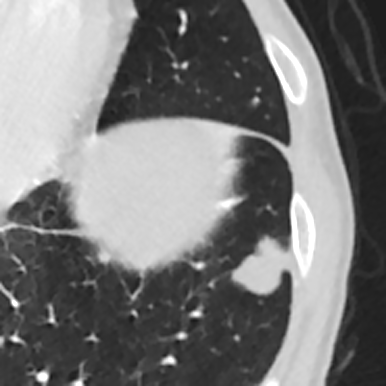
Thoracic CT, enlarged axial slice, lung window (level -450, width 1500 HU).
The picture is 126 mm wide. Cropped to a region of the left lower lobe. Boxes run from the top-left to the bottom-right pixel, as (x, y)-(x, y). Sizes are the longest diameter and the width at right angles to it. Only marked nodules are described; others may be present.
This slice shows a solid nodule of about 20 by 19 mm in the left lower lobe, against the costal pleura. It is dense throughout, with no ground-glass part. Its bounding box is (234, 236)-(291, 297).